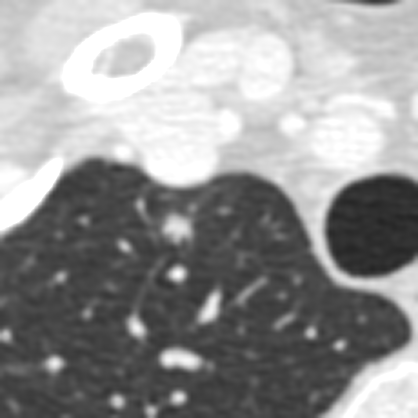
Thoracic CT, magnified axial image, lung window (level -500, width 1500 HU).
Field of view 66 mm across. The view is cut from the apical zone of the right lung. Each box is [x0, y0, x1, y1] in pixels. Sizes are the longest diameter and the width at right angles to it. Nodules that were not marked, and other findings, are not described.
There is a pulmonary nodule in the apical zone of the right lung, peripheral, measuring about 0.3 x 0.3 cm. Its bounding box is [167, 218, 188, 235].